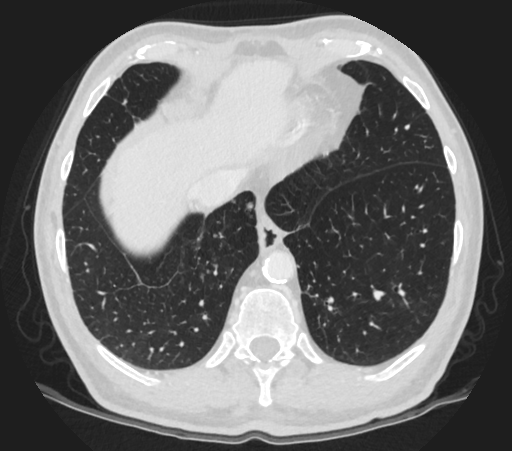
Thoracic CT, axial image, lung window (level -450, width 1500 HU).
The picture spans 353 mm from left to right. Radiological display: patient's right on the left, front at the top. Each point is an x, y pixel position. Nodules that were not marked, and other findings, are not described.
Findings: There is a nodule in the lung, measuring about 5 mm. It lies at (249, 205).
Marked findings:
Nodule in the lung, 5 mm.